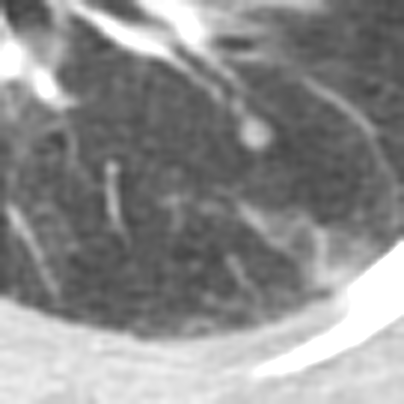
Thoracic CT, targeted axial image, lung window.
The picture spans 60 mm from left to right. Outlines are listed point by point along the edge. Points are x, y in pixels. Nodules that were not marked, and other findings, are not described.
On this image: There is a solid nodule in the lung, measuring about 5 mm. Its edge follows (247, 119) (245, 146) (271, 146) (275, 130) (263, 119).